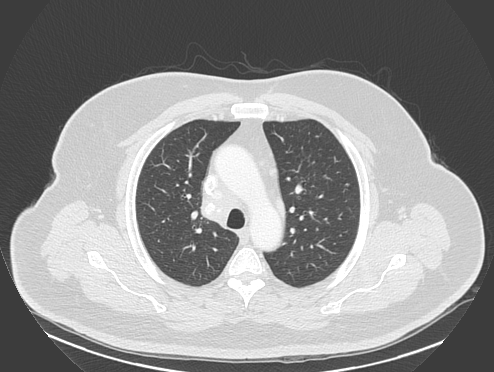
Thoracic CT, contrast-enhanced, axial slice, lung window.
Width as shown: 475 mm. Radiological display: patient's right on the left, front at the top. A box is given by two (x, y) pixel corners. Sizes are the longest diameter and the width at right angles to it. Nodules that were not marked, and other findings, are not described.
A solid lesion is seen in the right upper zone, abutting the mediastinal or hilar structures; it measures about 40 by 38 mm on this slice. It is dense throughout, with no ground-glass part. It lies within (203, 184)-(241, 225).